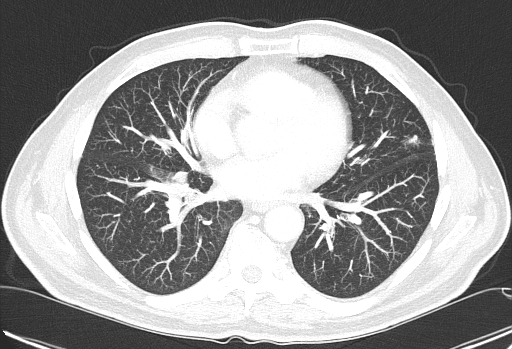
Thoracic CT with intravenous contrast, axial MIP over 8 mm, lung window settings.
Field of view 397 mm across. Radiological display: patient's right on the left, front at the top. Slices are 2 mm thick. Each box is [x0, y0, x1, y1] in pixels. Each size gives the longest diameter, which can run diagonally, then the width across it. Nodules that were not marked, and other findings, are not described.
This projection shows a solid nodule of about 0.9 x 0.6 cm in the left lung. It lies within [409, 135, 419, 143].